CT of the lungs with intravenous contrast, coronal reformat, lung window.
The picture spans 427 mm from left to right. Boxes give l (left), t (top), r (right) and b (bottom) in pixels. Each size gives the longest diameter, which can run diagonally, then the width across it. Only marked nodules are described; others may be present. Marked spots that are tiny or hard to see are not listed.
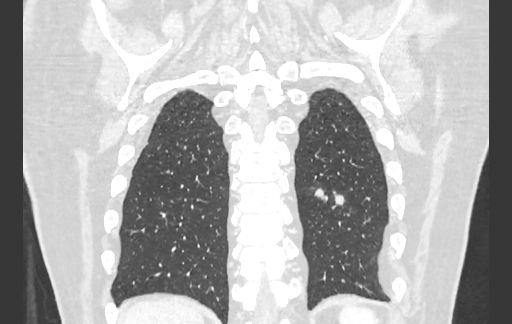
On this image: At least two nodules are seen on this plane. (1) Solid nodule, 12 by 8 mm, in the left lung, within l=315, t=188, r=324, b=198. (2) 10 by 8 mm solid nodule in the left lower lobe, within l=336, t=195, r=343, b=204.
Impression: Multiple pulmonary nodules in the left lung, up to 12 mm here.